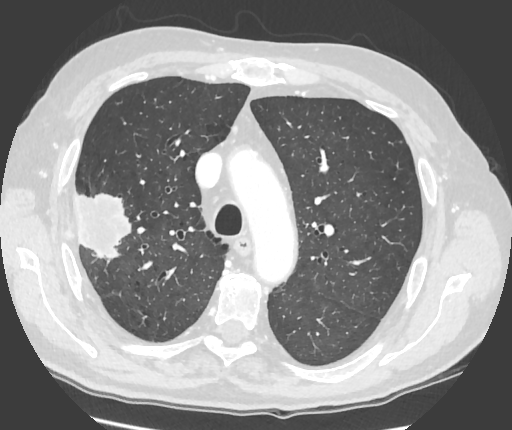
CT of the lungs, whole-chest slice followed by magnified views.
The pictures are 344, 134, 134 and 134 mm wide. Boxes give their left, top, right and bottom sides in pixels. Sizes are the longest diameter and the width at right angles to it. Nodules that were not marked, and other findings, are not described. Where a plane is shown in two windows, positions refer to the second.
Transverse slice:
Solid mass in the right upper lobe, in contact with the chest wall pleura, about 53 x 42 mm. It lies within left=75, top=192, right=133, bottom=262.
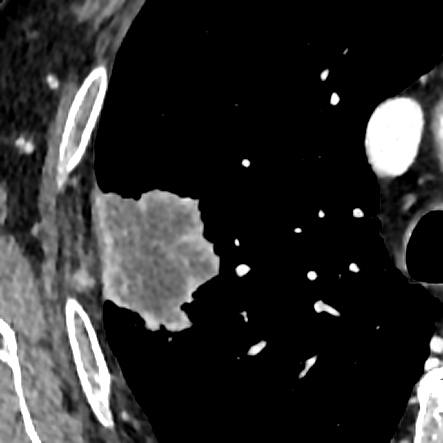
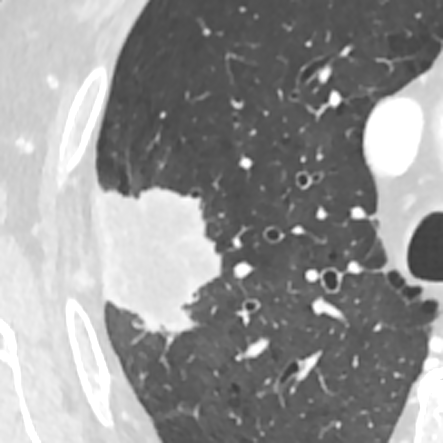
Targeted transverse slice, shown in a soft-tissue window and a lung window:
The mass measures about 53 x 42 mm here. On the soft-tissue window it remains visible, about 40 HU. Its bounding box is left=96, top=185, right=226, bottom=342.
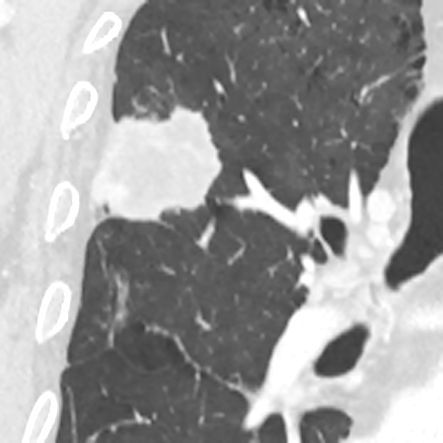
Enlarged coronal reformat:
The mass measures about 45 x 37 mm here. It lies within left=91, top=109, right=224, bottom=221.
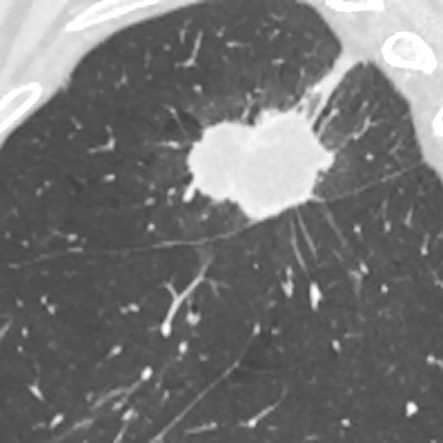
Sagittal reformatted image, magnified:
About 47 x 37 mm here. Location on the image: left=185, top=106, right=336, bottom=221.
IMPRESSION: Solid mass in the right upper lobe. It has a volume of about 30 mL and a craniocaudal extent of 35 mm.